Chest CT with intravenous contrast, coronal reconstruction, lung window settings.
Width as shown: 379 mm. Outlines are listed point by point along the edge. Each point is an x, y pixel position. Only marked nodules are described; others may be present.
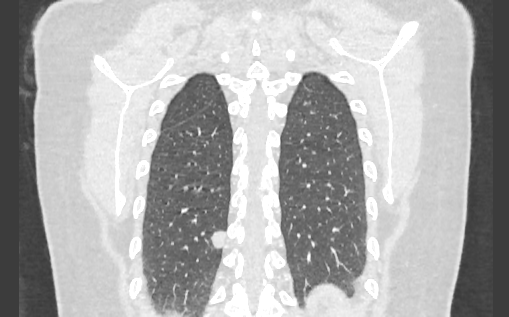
{"findings": "A solid nodule is seen in the right basal zone; it measures about 14 x 11 mm on this plane.", "position": "Its outline runs through 225,231 217,231 211,237 211,240 215,245 215,247 221,247 223,245 226,237.", "impression": "Right basal lung: solid nodule, 14 mm."}